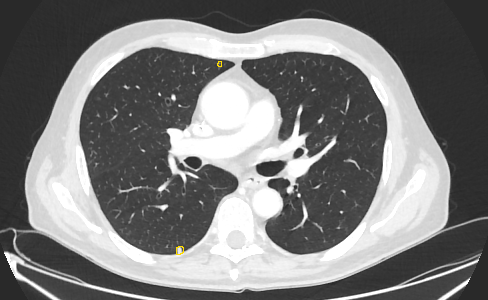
CT of the chest, axial image, lung window.
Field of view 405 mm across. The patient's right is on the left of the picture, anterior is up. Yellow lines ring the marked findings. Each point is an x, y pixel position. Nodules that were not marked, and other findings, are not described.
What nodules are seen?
There are two pulmonary nodules on this slice. (1) 6 mm pulmonary nodule in the right mid zone, posterior, abutting the pleura, at (179, 250). (2) Pulmonary nodule, 3 mm, in the right mid lung, anterior, at (219, 64).